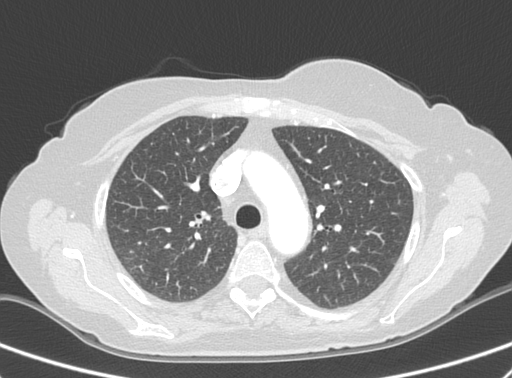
CT of the chest, contrast-enhanced, series of seven axial images, cranial to caudal, lung window settings.
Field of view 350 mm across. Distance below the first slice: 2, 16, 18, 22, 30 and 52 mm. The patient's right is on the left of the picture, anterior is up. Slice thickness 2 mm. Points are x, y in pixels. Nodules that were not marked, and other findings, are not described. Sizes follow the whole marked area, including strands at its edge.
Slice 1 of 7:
This slice shows a lung nodule of about 0.4 x 0.4 cm in the right upper lung. Location on the image: (198, 221).
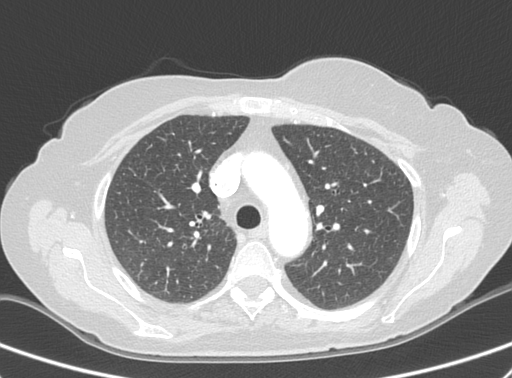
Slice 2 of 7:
This slice shows a lung nodule of about 0.4 x 0.3 cm in the right upper lung. It lies at (199, 221).
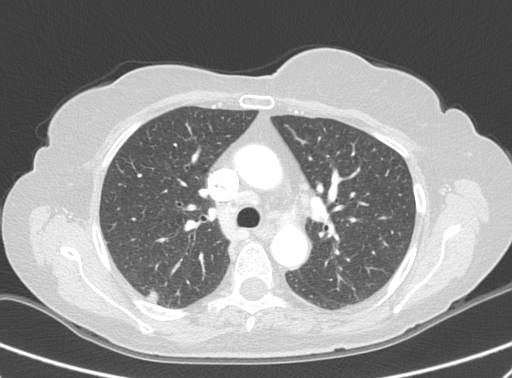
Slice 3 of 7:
There is a solid lung nodule in the right lung, posteriorly, measuring about 1.0 x 0.8 cm. This slice passes near its upper edge. Position: (153, 296).
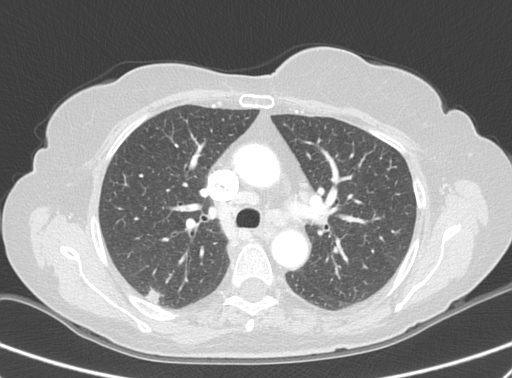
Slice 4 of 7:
There is a solid lung nodule in the right lung, posterior, measuring about 1.0 x 1.0 cm. It is larger on the slices below. Location on the image: (153, 297).
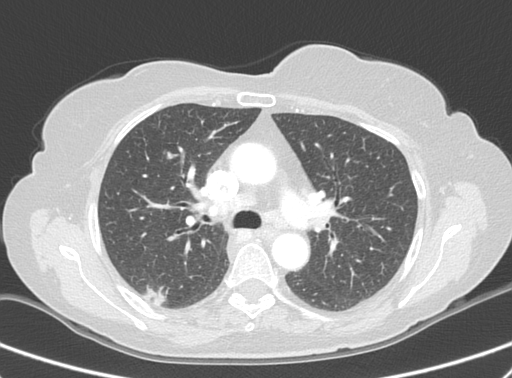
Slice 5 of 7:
This slice shows at least two nodules. (1) 1.8 x 1.4 cm cluster of touching nodules or irregular nodule in the right lung, posteriorly, against the costal pleura, at (157, 297). (2) 0.7 x 0.6 cm solid lung nodule in the right lung, anterior, at (170, 156).
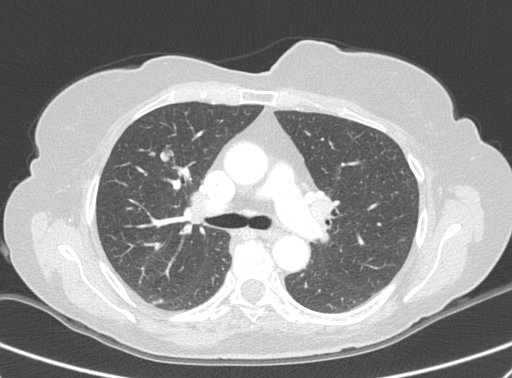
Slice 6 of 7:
This slice shows three pulmonary nodules. (1) Lung nodule, 0.4 x 0.4 cm, in the right lung, anterior, away from the chest wall, at (153, 154). (2) Solid lung nodule, 0.7 x 0.3 cm, in the right lung, posteriorly, at (160, 301). (3) 0.6 x 0.4 cm solid lung nodule in the right lung, anteriorly, at (164, 157).
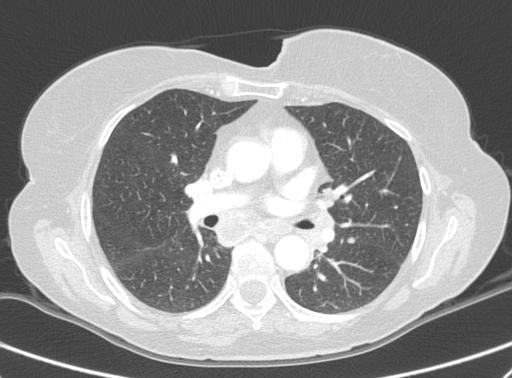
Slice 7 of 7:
A lung nodule is seen in the left mid zone; it measures about 0.5 x 0.5 cm on this slice. It lies at (351, 240).
Summary: These slices show multiple nodules in both lungs.